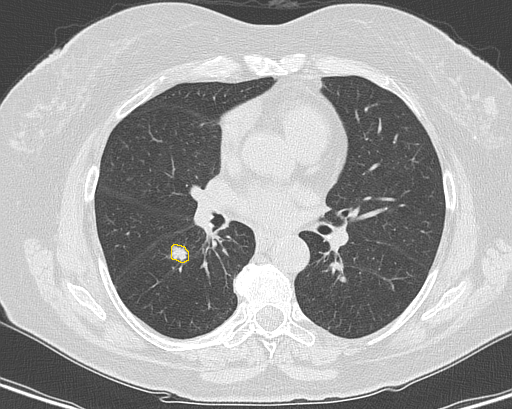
Thoracic CT, axial slice at the level of the middle lung zones, lung window settings.
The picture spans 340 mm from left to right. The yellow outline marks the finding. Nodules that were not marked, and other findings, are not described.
A solid lung nodule is seen in the mid zone of the right lung, away from the chest wall; it measures about 13 by 10 mm on this slice. It is dense throughout, with no ground-glass part.